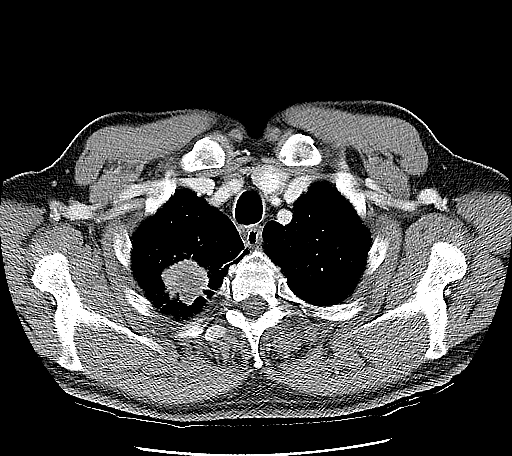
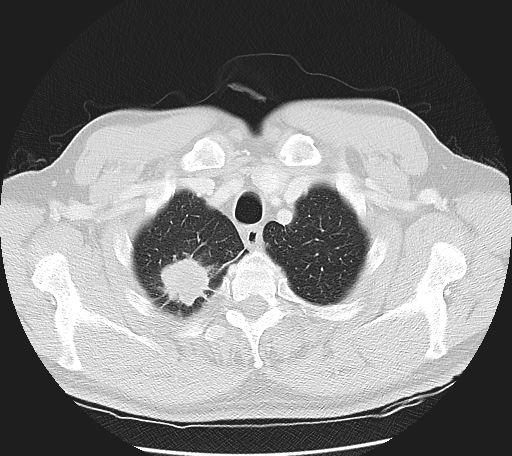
Chest CT with intravenous contrast, axial slice, mediastinal window, then lung window.
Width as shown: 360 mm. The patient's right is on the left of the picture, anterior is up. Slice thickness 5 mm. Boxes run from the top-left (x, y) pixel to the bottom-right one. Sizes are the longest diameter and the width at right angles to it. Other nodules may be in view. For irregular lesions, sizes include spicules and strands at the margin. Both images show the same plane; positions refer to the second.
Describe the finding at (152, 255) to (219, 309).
Solid mass in the right upper lobe, about 54 x 37 mm. It is of uniform soft-tissue density and hides the vessels within it. It is of soft-tissue attenuation, about 60 HU.